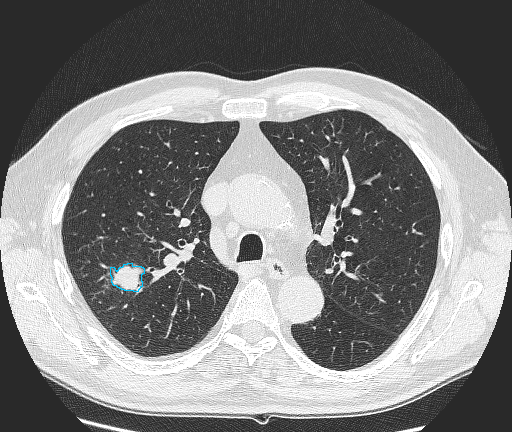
Chest CT, transverse slice, lung window.
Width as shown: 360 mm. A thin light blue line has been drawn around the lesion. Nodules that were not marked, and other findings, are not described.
There is a solid mass in the right upper lung, measuring about 2.4 x 2.0 cm.